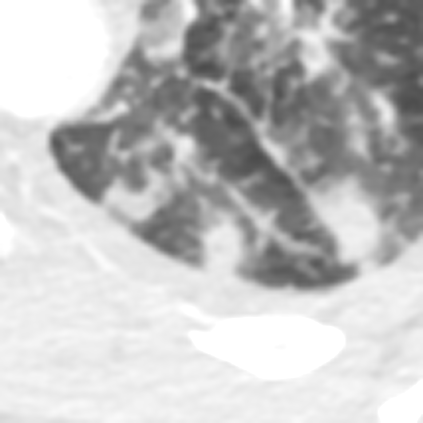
CT of the lungs, targeted axial slice, lung window settings.
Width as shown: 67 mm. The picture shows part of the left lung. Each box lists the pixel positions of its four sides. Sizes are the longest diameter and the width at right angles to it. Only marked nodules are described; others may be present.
On this image: There are three pulmonary nodules on this slice. (1) Lesion, 0.7 x 0.4 cm, in the left lung, within left=115, top=190, right=157, bottom=220. (2) Lesion, 0.8 x 0.8 cm, in the left lung, within left=202, top=223, right=248, bottom=272. (3) Lesion, 1.4 x 1.1 cm, in the left lung, within left=306, top=175, right=379, bottom=264.
Conclusion: Multiple pulmonary nodules, up to 1.4 cm here.